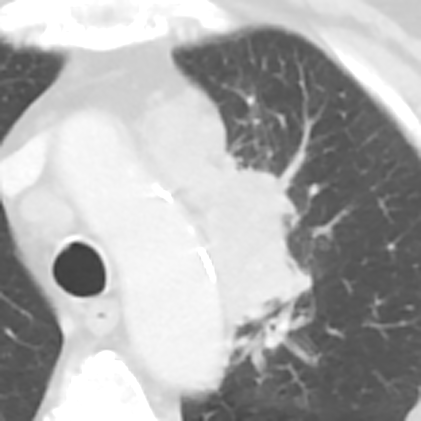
Chest CT, magnified axial slice, lung window settings.
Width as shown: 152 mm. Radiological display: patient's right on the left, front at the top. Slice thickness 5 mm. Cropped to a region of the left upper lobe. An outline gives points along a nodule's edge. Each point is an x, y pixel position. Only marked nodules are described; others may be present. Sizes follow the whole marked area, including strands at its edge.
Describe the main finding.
A group of merging nodules or irregular mass is seen in the left upper lobe, abutting the mediastinal or hilar structures; it measures about 90 x 48 mm on this slice.
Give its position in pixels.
Its edge follows 191,86 151,117 148,147 208,231 221,263 233,326 249,328 301,298 315,283 290,247 299,213 274,176 249,170 229,150 215,104.